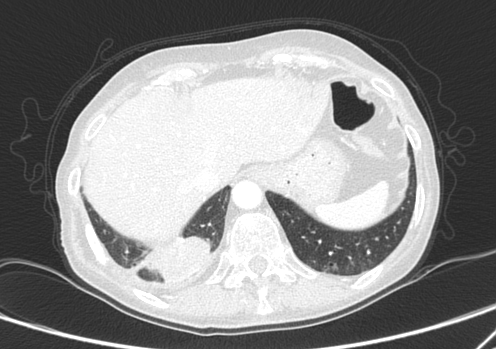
Thoracic CT, axial image, lung window (level -550, width 1400 HU).
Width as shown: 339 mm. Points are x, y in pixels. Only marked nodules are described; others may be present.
FINDINGS: A solid lesion is seen in the right basal zone, posteriorly; it measures about 51 x 31 mm on this slice. It lies at (179, 260).